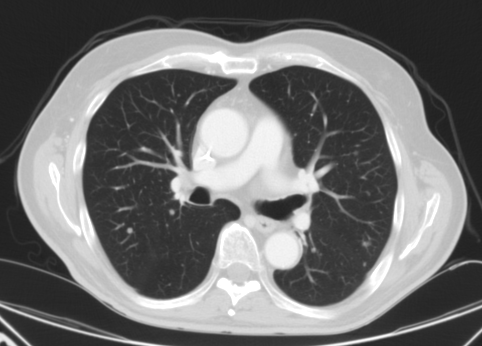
Thoracic CT, contrast-enhanced, series of seven axial images, cranial to caudal, lung window settings.
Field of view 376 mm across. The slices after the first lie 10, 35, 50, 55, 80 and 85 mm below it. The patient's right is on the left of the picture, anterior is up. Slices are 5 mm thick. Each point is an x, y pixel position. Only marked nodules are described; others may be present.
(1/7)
This slice shows four pulmonary nodules. (1) 6 mm lung nodule in the right mid zone, surrounded by aerated lung, at (129, 230). (2) 6 mm lung nodule in the right mid lung, at (170, 212). (3) 5 mm lung nodule in the left mid lung, posterior, at (313, 251). (4) Lung nodule, 4 mm, in the left mid lung, posterior, close to the pleura, at (365, 264).
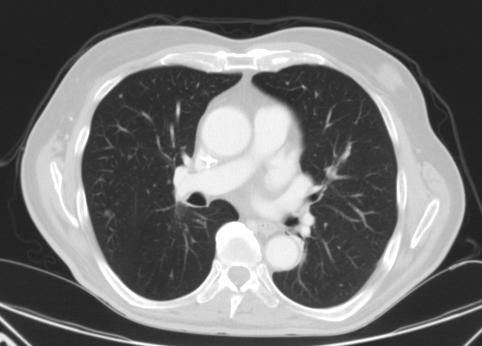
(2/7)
Four nodules are seen on this slice. (1) Lung nodule, 6 by 4 mm, in the right mid lung, at (107, 213). (2) Lung nodule, 4 mm, in the right mid zone, anterior, subpleural, at (120, 95). (3) Lung nodule, 3 mm, in the left mid zone, anterior, at (288, 83). (4) Solid lung nodule, 12 by 8 mm, in the mid zone of the left lung, away from the chest wall, at (331, 172).
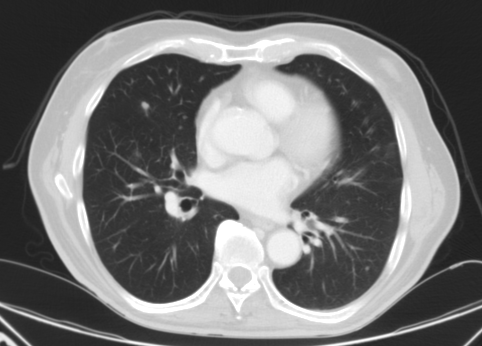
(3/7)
There are four pulmonary nodules on this slice. (1) 7 by 5 mm lung nodule in the right mid zone, anteriorly, away from the chest wall, at (145, 105). (2) Lung nodule, 4 mm, in the right mid lung, away from the chest wall, at (179, 127). (3) Lung nodule, 4 mm, in the mid zone of the right lung, anterior, at (185, 117). (4) Lung nodule, 4 mm, in the left lung, posteriorly, subpleural, at (367, 268).
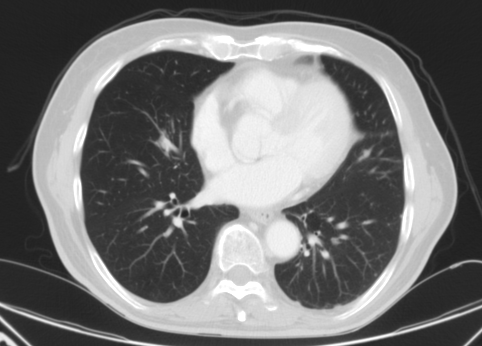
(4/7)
This slice shows two pulmonary nodules. (1) 16 by 10 mm solid lung nodule in the right lung, surrounded by aerated lung, at (165, 144). (2) Lung nodule, 7 by 5 mm, in the left lower lung, posterior, at (335, 241).
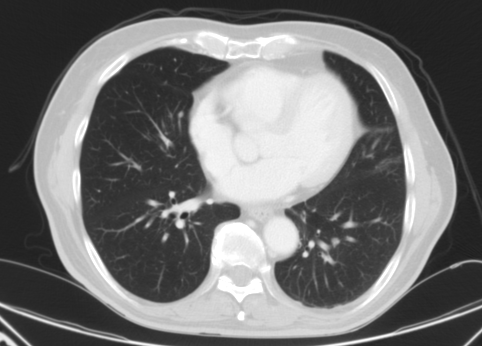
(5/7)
Two nodules are seen on this slice. (1) 6 by 4 mm lung nodule in the right lower lung, anterior, at (181, 114). (2) 8 mm lung nodule in the lower zone of the left lung, posterior, away from the chest wall, at (336, 242).
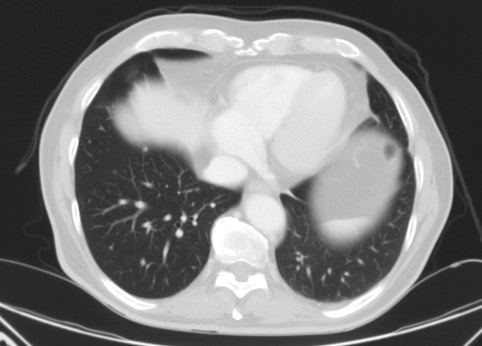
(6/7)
There are four pulmonary nodules on this slice. (1) 4 mm lung nodule in the lower zone of the right lung, surrounded by aerated lung, at (114, 170). (2) 7 mm lung nodule in the lower zone of the right lung, posteriorly, surrounded by aerated lung, at (142, 261). (3) Lung nodule, 5 mm, in the right lower zone, surrounded by aerated lung, at (145, 148). (4) Lung nodule, 5 mm, in the right lower lung, at (196, 189).
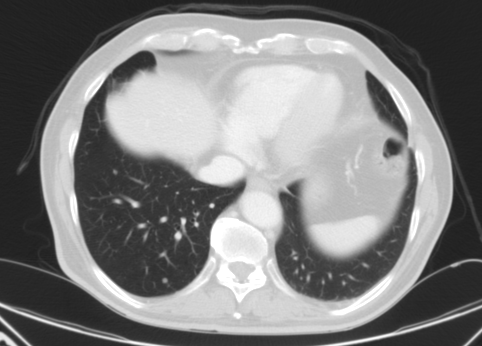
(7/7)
There are two pulmonary nodules on this slice. (1) Lung nodule, 5 mm, in the right lower zone, surrounded by aerated lung, at (114, 171). (2) Lung nodule, 5 mm, in the right lower zone, posterior, subpleural, at (165, 281).
Conclusion: These slices show multiple nodules in both lungs.